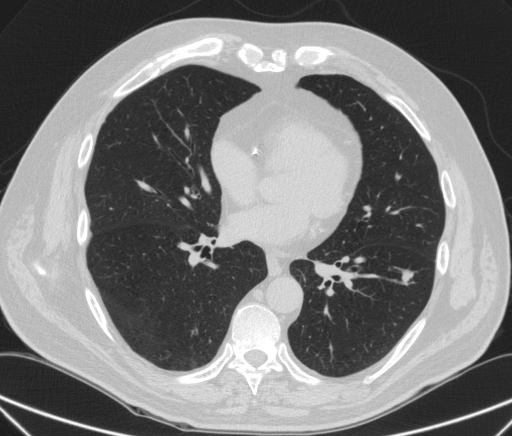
Thoracic CT, an overview slice, then enlarged views.
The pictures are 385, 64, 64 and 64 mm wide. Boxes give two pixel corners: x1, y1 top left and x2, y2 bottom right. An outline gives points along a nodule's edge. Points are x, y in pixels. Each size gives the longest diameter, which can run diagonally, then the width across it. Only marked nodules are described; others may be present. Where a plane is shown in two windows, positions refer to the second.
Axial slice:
A solid pulmonary nodule is seen in the left lung, away from the chest wall; it measures about 11 x 9 mm on this slice. Its bounding box is x1=402 y1=269 x2=413 y2=282.
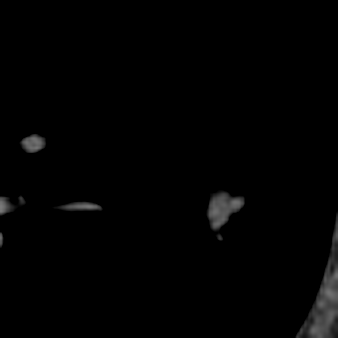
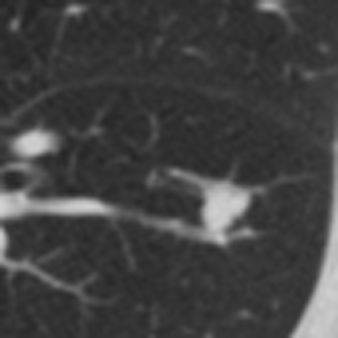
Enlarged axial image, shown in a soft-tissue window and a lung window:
The pulmonary nodule measures about 11 x 9 mm here. Its outline runs through 224,180 207,189 203,224 212,233 228,233 249,209 249,192.
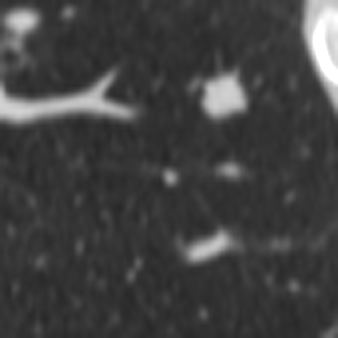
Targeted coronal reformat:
The pulmonary nodule measures about 9 mm here. Its outline runs through 235,74 225,74 208,86 206,106 217,115 225,105 246,102.
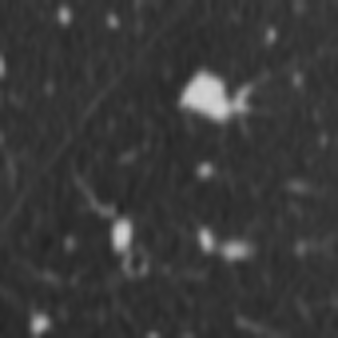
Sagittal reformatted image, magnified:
About 10 x 7 mm here. Its edge follows 189,85 188,104 207,105 213,120 232,114 233,104 220,80 206,74.
Impression: Solid pulmonary nodule in the left lung. It is 11 x 9 mm at its widest and spans 9 mm craniocaudally.